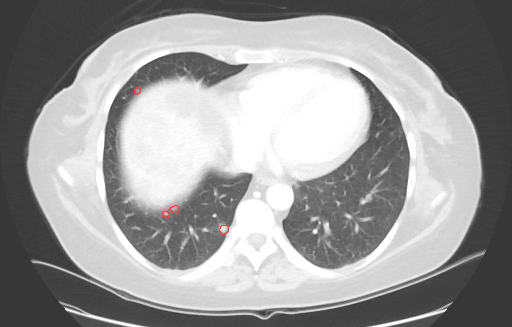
Chest CT, contrast-enhanced, transverse slice, lung window (level -600, width 1500 HU).
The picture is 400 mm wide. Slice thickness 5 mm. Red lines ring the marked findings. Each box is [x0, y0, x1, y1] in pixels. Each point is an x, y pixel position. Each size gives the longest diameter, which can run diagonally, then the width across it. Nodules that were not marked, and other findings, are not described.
Findings: This slice shows four pulmonary nodules. (1) 0.4 x 0.4 cm nodule in the right lower zone, anteriorly, at (137, 90). (2) Nodule, 0.5 x 0.4 cm, in the lower zone of the right lung, posterior, at (166, 214). (3) Nodule, 0.6 x 0.5 cm, in the right lower zone, posterior, within [170, 206, 177, 212]. (4) Solid nodule, 0.7 x 0.6 cm, in the right lower lobe, posteriorly, within [220, 226, 227, 233].
Impression: Multiple pulmonary nodules in the right lung, up to 0.7 cm here.